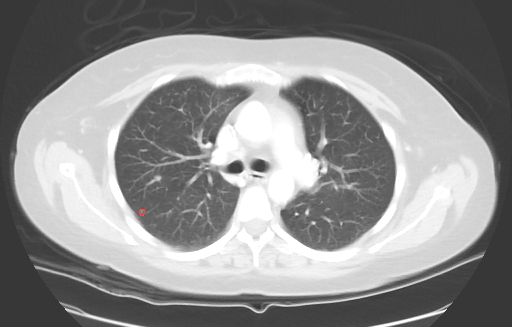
Thoracic CT, contrast-enhanced, axial image, lung window settings.
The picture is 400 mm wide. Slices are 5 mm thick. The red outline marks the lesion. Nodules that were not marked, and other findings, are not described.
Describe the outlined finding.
Nodule in the right lung, posteriorly, peripheral, about 4 mm.
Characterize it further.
Distance to the pleura is about 4 mm.